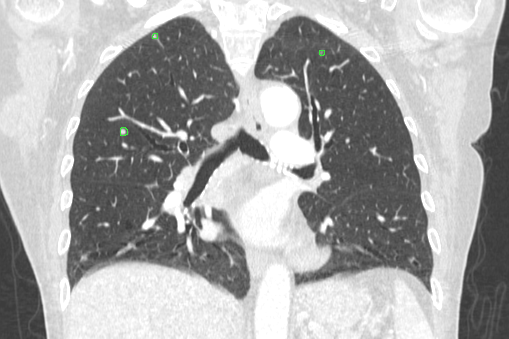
Thoracic CT with intravenous contrast, coronal reformatted image, lung window.
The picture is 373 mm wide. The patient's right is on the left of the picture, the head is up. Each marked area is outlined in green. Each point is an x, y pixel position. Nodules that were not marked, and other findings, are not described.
There are three pulmonary nodules on this plane. (1) Nodule, 5 mm, in the upper zone of the right lung, at (123, 131). (2) 3 mm solid nodule in the right apical zone, at (155, 35). (3) 3 mm nodule in the left apical lung, at (321, 52).